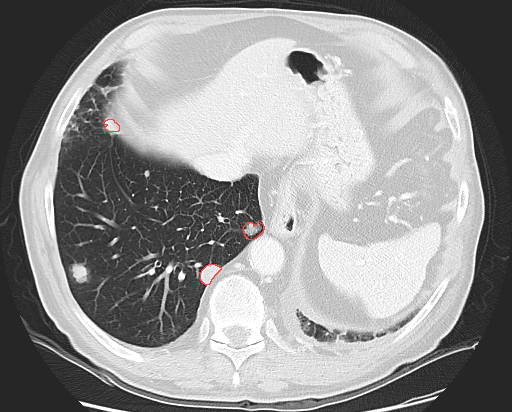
CT of the chest, axial slice, lung window (level -500, width 1500 HU).
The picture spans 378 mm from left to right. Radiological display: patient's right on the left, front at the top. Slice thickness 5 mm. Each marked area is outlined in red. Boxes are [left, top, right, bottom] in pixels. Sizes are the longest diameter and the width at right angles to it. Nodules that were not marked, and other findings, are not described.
FINDINGS: This slice shows three pulmonary nodules. (1) 1.1 x 0.8 cm nodule in the right lower zone, anteriorly, within [105, 120, 118, 130]. (2) 1.6 x 1.2 cm nodule in the right lower lung, posteriorly, within [201, 265, 220, 283]. (3) Nodule, 1.5 x 1.2 cm, abutting the pleura, within [244, 223, 263, 238].
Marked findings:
Multiple pulmonary nodules, up to 1.6 cm here.